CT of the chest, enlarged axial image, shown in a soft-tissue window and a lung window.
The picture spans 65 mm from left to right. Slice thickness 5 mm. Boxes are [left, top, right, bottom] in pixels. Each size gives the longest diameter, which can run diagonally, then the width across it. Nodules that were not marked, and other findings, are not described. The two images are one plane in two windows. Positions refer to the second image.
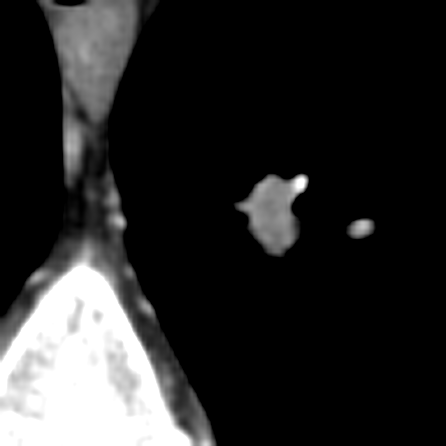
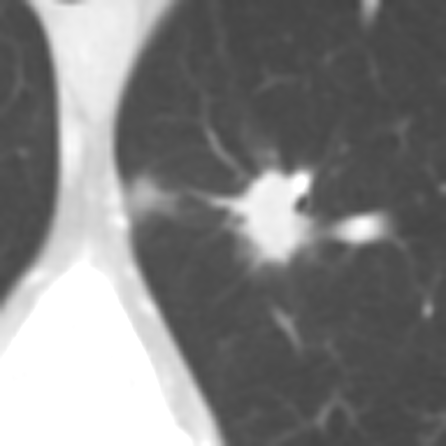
FINDINGS: There is a solid nodule in the lung, surrounded by aerated lung, measuring about 1.3 x 1.2 cm. It is of uniform soft-tissue density and hides the vessels within it. Position: [237, 177, 320, 264].
IMPRESSION: Solid nodule in the lung, 1.3 cm.